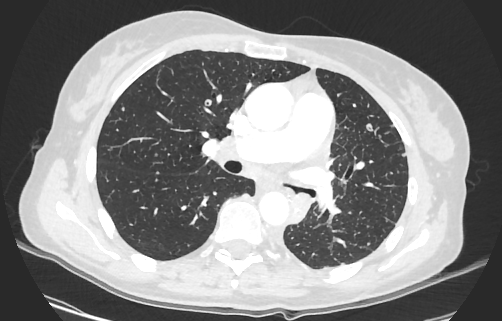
CT of the lungs with intravenous contrast, axial image, lung window settings.
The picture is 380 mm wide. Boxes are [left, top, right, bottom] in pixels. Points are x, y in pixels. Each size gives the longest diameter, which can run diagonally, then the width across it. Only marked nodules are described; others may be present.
FINDINGS: Ten nodules are seen on this slice. (1) Nodule, 4 mm, in the right mid zone, anterior, at (123, 110). (2) Nodule, 4 mm, in the right mid zone, at (156, 154). (3) 3 mm nodule in the right mid lung, surrounded by aerated lung, at (156, 180). (4) 3 mm nodule in the right mid zone, surrounded by aerated lung, at (157, 172). (5) Nodule, 6 mm, in the right mid lung, anterior, surrounded by aerated lung, within [205, 100, 212, 106]. (6) 3 mm nodule in the mid zone of the left lung, posterior, at (368, 227). (7) Nodule, 4 mm, in the mid zone of the left lung, posterior, subpleural, at (368, 244). (8) Nodule, 7 x 5 mm, in the mid zone of the left lung, within [367, 124, 373, 131]. (9) Nodule, 4 mm, in the mid zone of the left lung, at (380, 136). (10) Nodule, 4 mm, in the left mid lung, abutting the pleura, at (404, 155).
Impression: Ten pulmonary nodules in both lungs, the largest 7 mm on this slice.